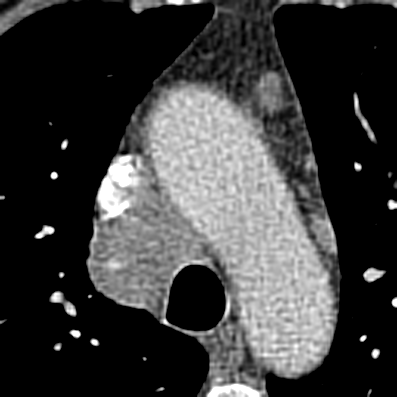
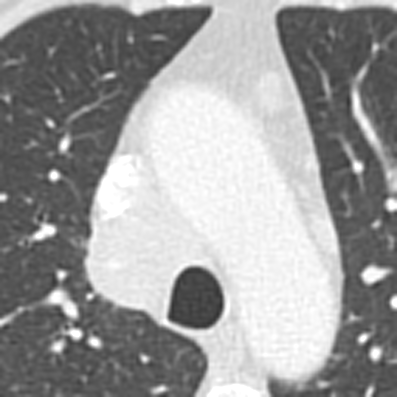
Chest CT, axial image, magnified, shown in a soft-tissue window and a lung window.
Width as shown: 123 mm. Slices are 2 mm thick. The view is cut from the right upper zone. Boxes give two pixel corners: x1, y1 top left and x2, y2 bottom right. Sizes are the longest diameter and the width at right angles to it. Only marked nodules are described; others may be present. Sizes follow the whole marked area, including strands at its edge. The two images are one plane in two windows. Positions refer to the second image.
Description: A solid lesion is seen in the upper zone of the right lung, against the mediastinum or hilum; it measures about 4.6 x 4.0 cm on this slice. It is dense throughout, with no ground-glass part. On the soft-tissue window it remains visible, about 40 HU. Its bounding box is x1=87 y1=171 x2=215 y2=318.
Summary: 4.6 cm solid lesion in the upper zone of the right lung.